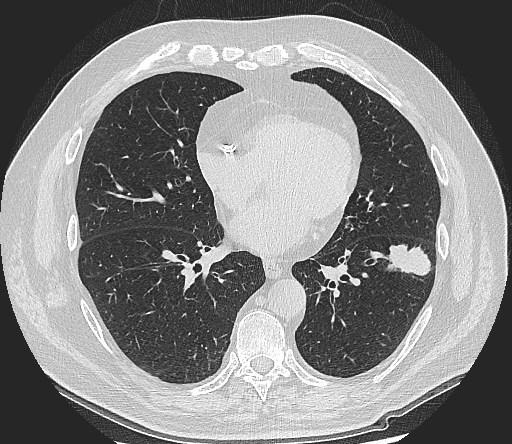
CT of the chest, axial slice, lung window.
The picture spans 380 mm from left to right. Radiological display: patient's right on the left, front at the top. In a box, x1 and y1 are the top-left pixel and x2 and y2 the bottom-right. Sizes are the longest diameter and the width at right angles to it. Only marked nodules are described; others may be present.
{"findings": "This slice shows a solid mass of about 35 x 22 mm in the left lung.", "appearance": "It is of uniform soft-tissue density and hides the vessels within it.", "position": "It lies within x1=388 y1=245 x2=430 y2=275."}